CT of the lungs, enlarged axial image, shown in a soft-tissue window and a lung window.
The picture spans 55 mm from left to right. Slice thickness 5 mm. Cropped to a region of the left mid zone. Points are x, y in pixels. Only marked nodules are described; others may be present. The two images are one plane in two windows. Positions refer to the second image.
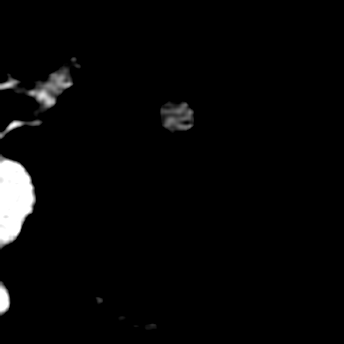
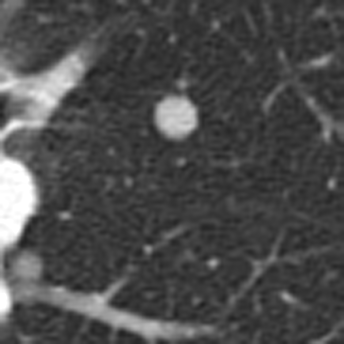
- Findings: There are two pulmonary nodules on this slice. (1) Pulmonary nodule, 0.6 x 0.5 cm, in the left lung, at (25, 266). (2) 0.8 x 0.7 cm pulmonary nodule in the mid zone of the left lung, surrounded by aerated lung, at (174, 119).
- Impression: Multiple pulmonary nodules, up to 0.8 cm here.